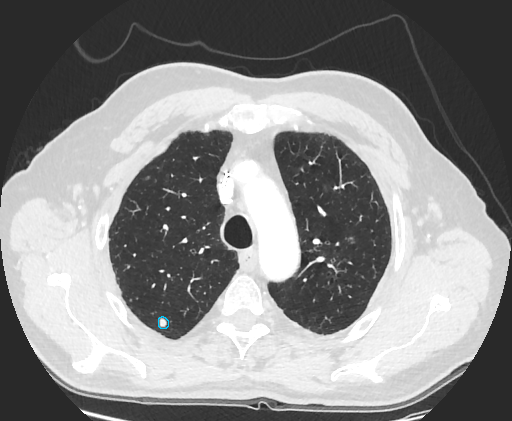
Chest CT, axial slice, lung window.
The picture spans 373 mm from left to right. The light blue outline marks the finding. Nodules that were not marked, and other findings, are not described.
This slice shows a solid pulmonary nodule of about 0.8 x 0.7 cm in the upper zone of the right lung, posterior, close to the pleura. Distance to the pleura is about 4 mm.